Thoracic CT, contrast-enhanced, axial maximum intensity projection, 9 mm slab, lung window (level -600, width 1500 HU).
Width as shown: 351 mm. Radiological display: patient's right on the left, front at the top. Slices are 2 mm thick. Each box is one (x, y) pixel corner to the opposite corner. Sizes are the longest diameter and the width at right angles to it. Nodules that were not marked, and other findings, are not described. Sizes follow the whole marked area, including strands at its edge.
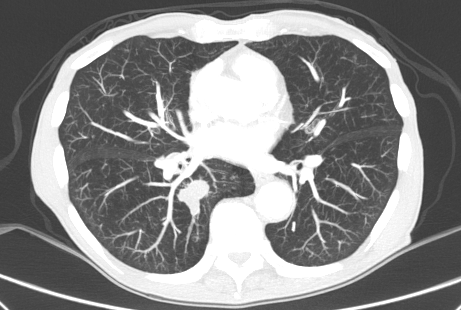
There is a solid nodule in the right lung, measuring about 31 by 25 mm. Position: (178, 178) to (210, 217).